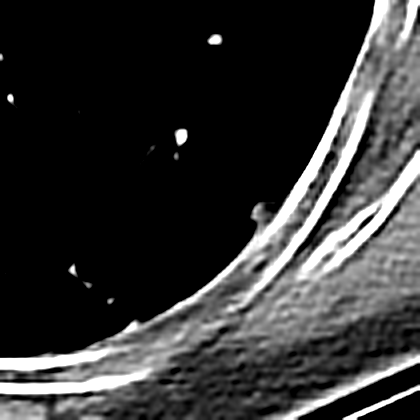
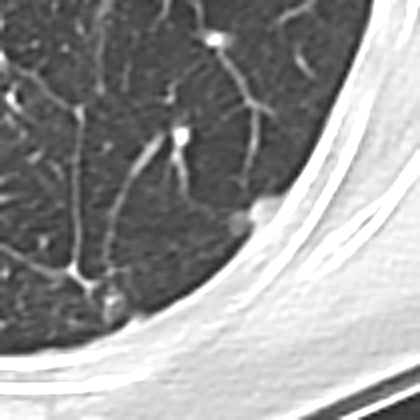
Chest CT, magnified transverse slice, mediastinal window, then lung window.
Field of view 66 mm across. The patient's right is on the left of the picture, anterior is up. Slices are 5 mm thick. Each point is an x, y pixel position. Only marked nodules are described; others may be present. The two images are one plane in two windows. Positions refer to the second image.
This slice shows a solid nodule of about 9 x 4 mm in the lung, abutting the pleura. It lies at (262, 210).